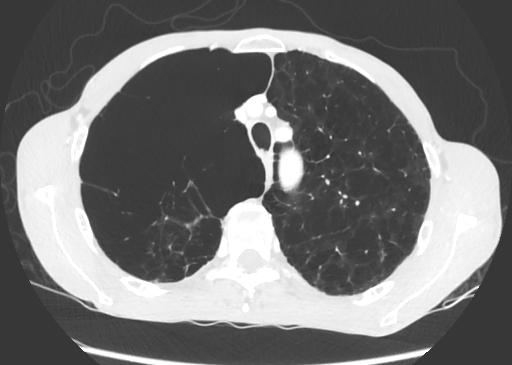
CT of the lungs, series of four axial images, cranial to caudal, lung window settings.
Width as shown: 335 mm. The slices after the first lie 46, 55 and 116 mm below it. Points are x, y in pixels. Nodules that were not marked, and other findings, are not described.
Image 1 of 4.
No nodule is recorded at this level.
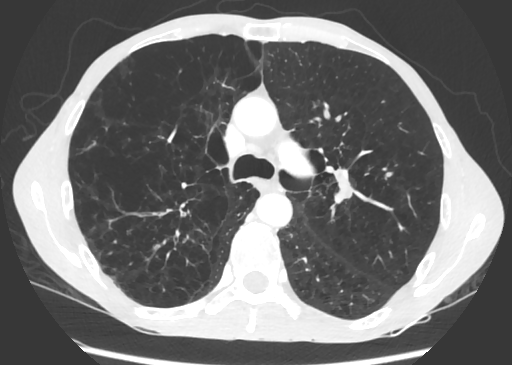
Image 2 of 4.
Solid nodule in the left mid zone, about 21 x 11 mm. Position: (345, 191).
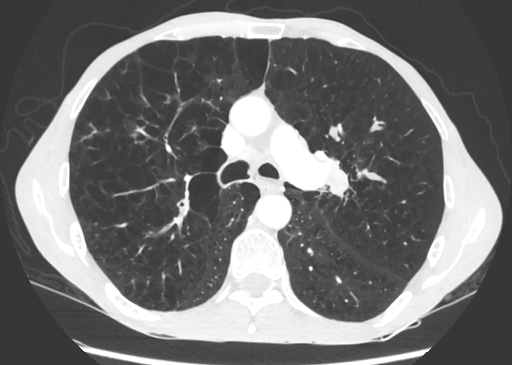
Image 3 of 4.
There is a solid nodule in the left mid lung, measuring about 26 x 16 mm. Position: (338, 182).
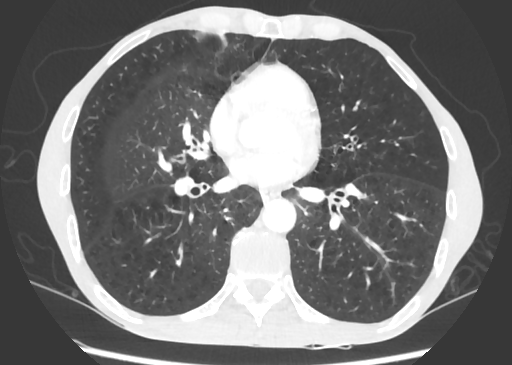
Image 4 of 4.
No nodule is recorded at this level.
IMPRESSION: Mass in the mid zone of the left lung, up to 26 mm on these images.